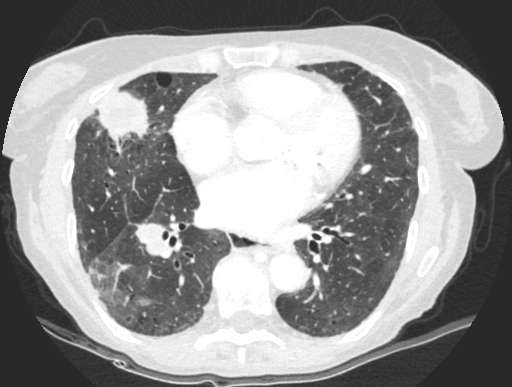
CT of the lungs, whole-chest slice followed by magnified views.
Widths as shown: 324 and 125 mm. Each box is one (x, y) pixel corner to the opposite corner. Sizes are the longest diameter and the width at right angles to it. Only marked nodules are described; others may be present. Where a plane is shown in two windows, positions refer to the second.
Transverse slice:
This slice shows a solid mass of about 36 by 32 mm in the right lung, anterior, in contact with the chest wall pleura. Its bounding box is (97, 88) to (149, 143).
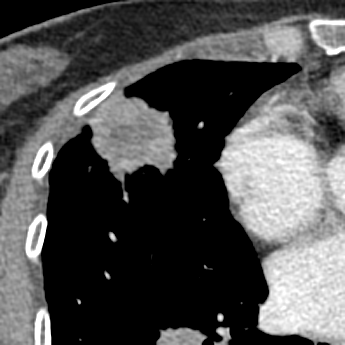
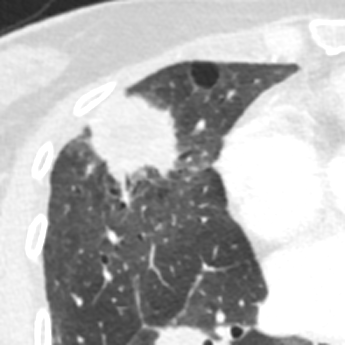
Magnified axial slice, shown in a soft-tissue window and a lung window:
Solid mass in the right lung, abutting the pleura, about 36 by 32 mm. On the soft-tissue window it remains visible, about 70 HU. It lies within (88, 90) to (179, 186).
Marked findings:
Solid mass in the right lung, up to 36 mm on these images.